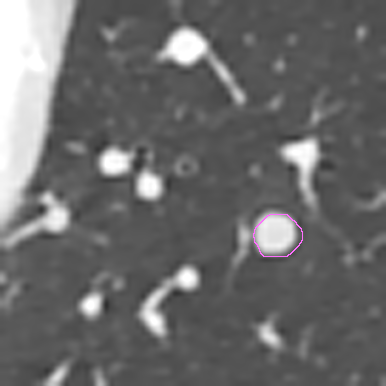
CT of the lungs, magnified transverse slice, lung window settings.
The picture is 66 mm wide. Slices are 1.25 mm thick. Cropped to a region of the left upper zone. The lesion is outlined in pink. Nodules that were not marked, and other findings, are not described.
- Findings: This slice shows a round solid pulmonary nodule of about 8 mm in the upper zone of the left lung, away from the chest wall.
- Impression: Solid pulmonary nodule in the upper zone of the left lung, 8 mm.